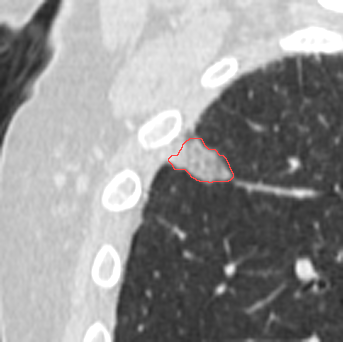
Chest CT, magnified coronal reformat, lung window.
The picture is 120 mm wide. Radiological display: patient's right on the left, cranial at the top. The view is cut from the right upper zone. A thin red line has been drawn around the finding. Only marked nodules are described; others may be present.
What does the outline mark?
This plane shows a lung nodule of about 2.2 x 1.3 cm in the right upper zone.